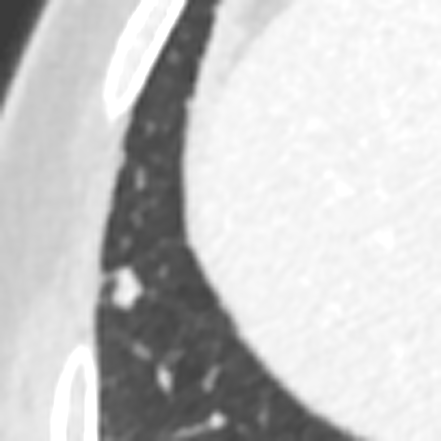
Thoracic CT, series of three enlarged axial images, cranial to caudal, lung window settings.
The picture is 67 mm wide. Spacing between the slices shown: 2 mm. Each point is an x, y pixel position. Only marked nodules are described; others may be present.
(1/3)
Nodule in the lung, about 0.5 x 0.4 cm. Location on the image: (128, 294).
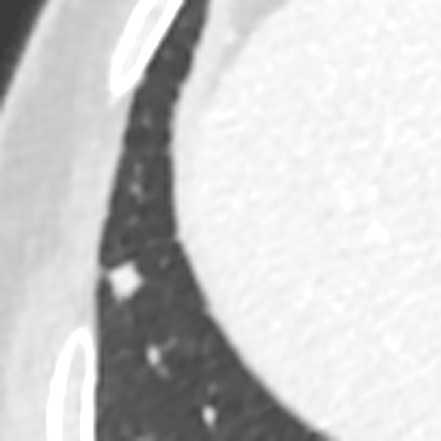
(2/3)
There is a nodule in the lung, measuring about 0.4 x 0.4 cm. Location on the image: (126, 281).
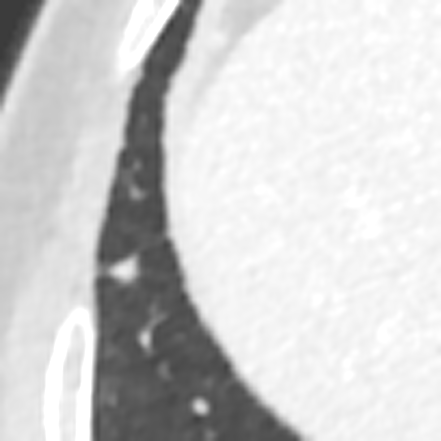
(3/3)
There is a nodule in the lung, measuring about 0.4 x 0.3 cm. This slice passes near its lower edge. It lies at (129, 272).
Conclusion: Nodule in the lung, up to 0.5 cm on these images.